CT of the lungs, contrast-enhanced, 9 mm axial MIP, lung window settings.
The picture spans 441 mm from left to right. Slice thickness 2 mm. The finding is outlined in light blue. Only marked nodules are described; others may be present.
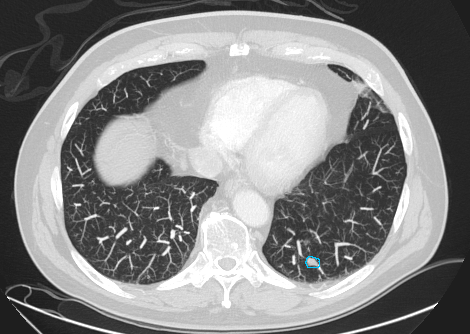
Solid nodule in the basal zone of the left lung, posteriorly, about 12 by 10 mm.